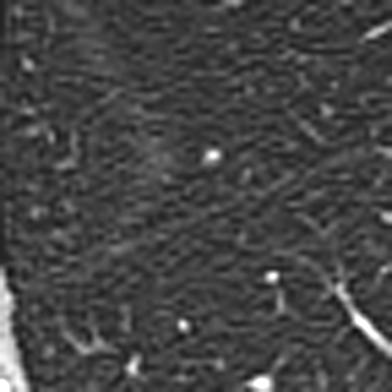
CT of the lungs, magnified axial image, lung window (level -500, width 1500 HU).
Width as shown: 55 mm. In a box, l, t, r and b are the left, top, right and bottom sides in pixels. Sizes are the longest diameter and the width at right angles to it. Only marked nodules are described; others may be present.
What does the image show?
This slice shows a nodule of about 3 mm in the lung.
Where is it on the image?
Position: l=203, t=149, r=222, b=167.